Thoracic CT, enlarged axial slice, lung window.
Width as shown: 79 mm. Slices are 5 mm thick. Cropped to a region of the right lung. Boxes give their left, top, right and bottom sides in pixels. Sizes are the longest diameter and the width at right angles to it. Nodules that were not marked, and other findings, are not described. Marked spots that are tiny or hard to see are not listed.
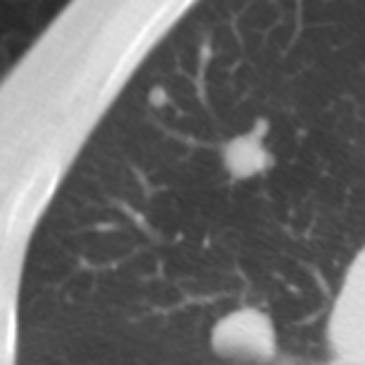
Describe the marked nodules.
This slice shows at least two nodules. (1) Pulmonary nodule, 0.5 x 0.4 cm, in the right lung, close to the pleura, within left=145, top=89, right=165, bottom=104. (2) 1.4 x 1.2 cm irregular nodule or cluster of touching nodules in the right lung, away from the chest wall, within left=225, top=118, right=277, bottom=180.